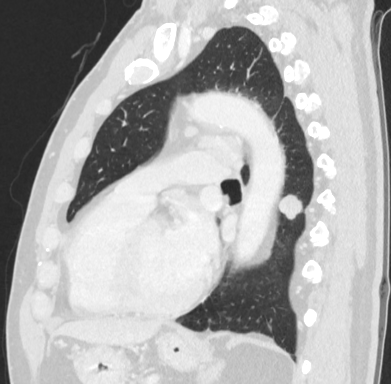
Chest CT, contrast-enhanced, sagittal reconstruction, lung window (level -500, width 1500 HU).
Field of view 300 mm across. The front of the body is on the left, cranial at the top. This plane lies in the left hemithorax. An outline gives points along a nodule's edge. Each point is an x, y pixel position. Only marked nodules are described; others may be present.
A solid pulmonary nodule is seen in the mid zone of the left lung, posterior; it measures about 19 by 17 mm on this plane. It is dense throughout, with no ground-glass part. Its edge follows (288, 195) (282, 200) (280, 203) (281, 210) (288, 216) (289, 219) (293, 219) (295, 214) (300, 210) (301, 204) (298, 199) (296, 199) (291, 195).